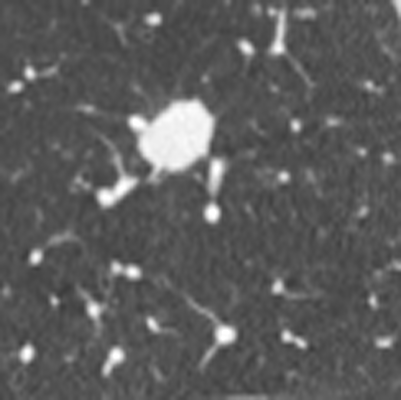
Thoracic CT, enlarged sagittal reformat, lung window (level -600, width 1500 HU).
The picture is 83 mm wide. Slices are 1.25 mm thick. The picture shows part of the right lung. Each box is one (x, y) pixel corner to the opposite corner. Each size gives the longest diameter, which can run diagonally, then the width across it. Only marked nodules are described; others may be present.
Description: This plane shows a solid pulmonary nodule of about 18 by 13 mm in the right lung. It is of uniform soft-tissue density and hides the vessels within it. Its bounding box is (141, 101) to (213, 176).
Impression: Right lung: solid pulmonary nodule, 18 mm.